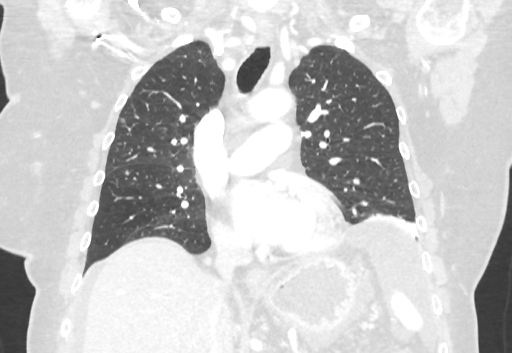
CT of the lungs, contrast-enhanced, coronal reformat, lung window.
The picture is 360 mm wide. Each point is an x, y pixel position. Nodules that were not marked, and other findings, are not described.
Findings: There is a pulmonary nodule in the right upper lobe, measuring about 4 mm. Location on the image: (123, 120).
Conclusion: 4 mm pulmonary nodule in the right upper lobe.